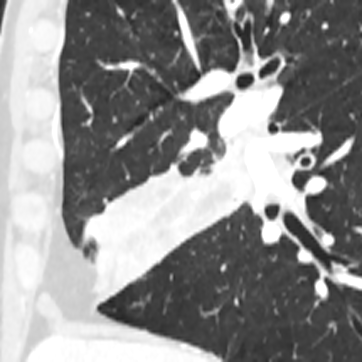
Chest CT, magnified sagittal reconstruction, lung window (level -550, width 1400 HU).
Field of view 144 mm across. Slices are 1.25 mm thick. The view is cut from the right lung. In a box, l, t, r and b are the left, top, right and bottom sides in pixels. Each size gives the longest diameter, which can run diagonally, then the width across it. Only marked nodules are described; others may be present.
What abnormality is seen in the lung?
This plane shows a solid lesion of about 79 x 43 mm in the right lung.
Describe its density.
It is of uniform soft-tissue density and hides the vessels within it.
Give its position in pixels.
Position: l=86, t=154, r=254, b=301.